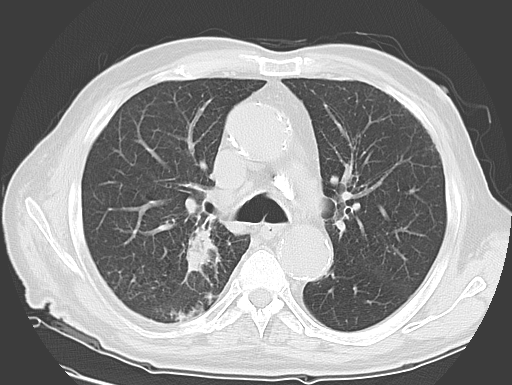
Thoracic CT, series of seven axial images, cranial to caudal, lung window settings.
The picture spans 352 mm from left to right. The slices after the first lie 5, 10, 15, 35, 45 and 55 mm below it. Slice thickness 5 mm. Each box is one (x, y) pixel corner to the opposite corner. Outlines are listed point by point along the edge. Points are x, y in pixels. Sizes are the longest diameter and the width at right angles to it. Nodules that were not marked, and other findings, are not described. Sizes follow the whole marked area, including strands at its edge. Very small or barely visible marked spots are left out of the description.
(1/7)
This slice shows three pulmonary lesions. (1) 12 x 7 mm solid lung nodule in the right mid lung, posteriorly, outline 194,311 190,311 187,315 185,313 180,313 179,318 181,320 185,320 186,318 191,319 194,315. (2) Solid mass, 32 x 20 mm, in the mid zone of the right lung, outline 208,230 200,231 193,240 193,244 187,253 189,271 199,269 202,263 208,262 210,248 215,252 218,252 217,247 211,242 209,235 210,231. (3) Lung nodule, 6 mm, in the right lung, posterior, within (206, 293) to (213, 299).
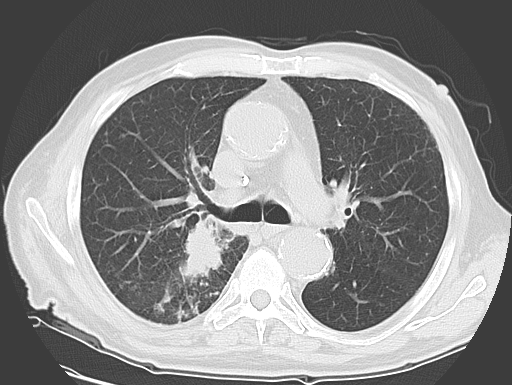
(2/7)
At least four lesions are seen on this slice. (1) 9 x 5 mm solid lung nodule in the right mid lung, posteriorly, within (163, 291) to (170, 303). (2) 6 mm solid lung nodule in the mid zone of the right lung, posteriorly, within (178, 310) to (184, 318). (3) 5 x 3 mm solid lung nodule in the right mid zone, posterior, at (196, 311). (4) 40 x 27 mm group of merging nodules or irregular mass in the right mid zone, outline 200,219 187,239 190,255 186,275 194,276 201,271 207,275 210,266 216,268 221,262 217,252 220,248 209,235 212,224 207,229.
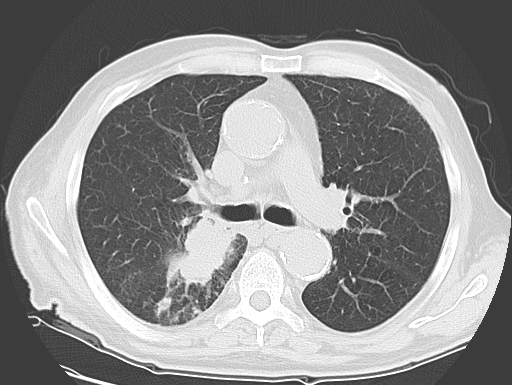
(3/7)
Four lesions are seen on this slice. (1) Solid lung nodule, 16 x 8 mm, in the mid zone of the right lung, posteriorly, subpleural, within (158, 297) to (171, 316). (2) 5 x 3 mm solid lung nodule in the right mid lung, posterior, peripheral, at (176, 318). (3) 5 mm solid lung nodule in the mid zone of the right lung, posteriorly, subpleural, at (197, 312). (4) 60 x 41 mm solid mass in the right mid zone, outline 235,231 213,223 208,212 203,212 187,237 186,251 176,254 172,260 168,285 177,271 187,283 207,284 212,273 223,264.
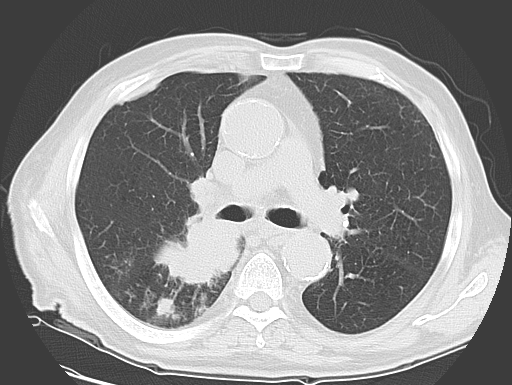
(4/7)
There are three pulmonary lesions on this slice. (1) Solid lung nodule, 14 x 12 mm, in the right mid lung, posterior, subpleural, outline 172,300 164,299 161,301 158,308 159,315 165,314 167,312 173,312 170,310 170,306 173,303. (2) 5 mm solid lung nodule in the mid zone of the right lung, posteriorly, close to the pleura, within (173, 315) to (179, 319). (3) 61 x 42 mm solid mass in the right mid zone, outline 240,225 216,221 210,214 191,227 188,247 171,246 161,263 169,266 174,277 183,276 188,283 204,283 218,270 227,271 238,255.
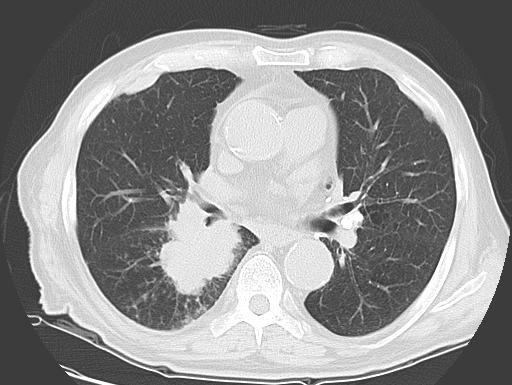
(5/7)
This slice shows a solid mass of about 68 x 59 mm in the mid zone of the right lung, abutting the mediastinal or hilar structures. Position: (159, 199) to (242, 296).
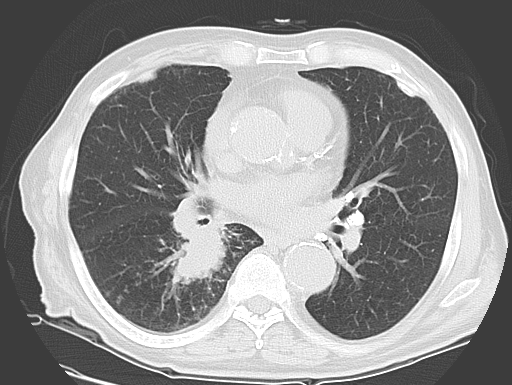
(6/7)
There is an irregular mass or group of merging nodules in the mid zone of the right lung, measuring about 57 x 47 mm. Its edge follows 227,221 214,220 208,227 199,227 194,208 177,216 175,228 189,242 182,246 187,254 176,269 173,283 201,279 221,268 225,247 218,229.
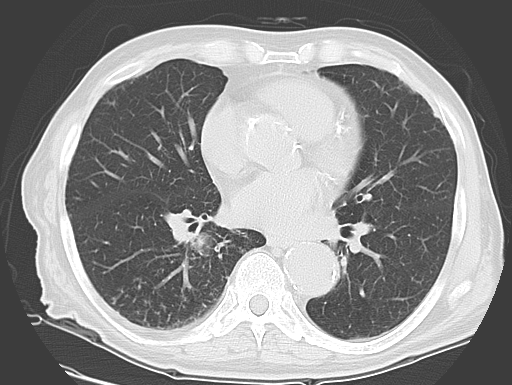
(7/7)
An irregular mass or group of merging nodules is seen in the right mid lung; it measures about 34 x 22 mm on this slice. Outline: 167,214 165,219 172,227 175,240 186,241 194,250 206,243 206,234 201,234 197,241 193,242 194,235 188,232 185,222 191,215 189,211.
Conclusion: Multiple pulmonary lesions in the right lung.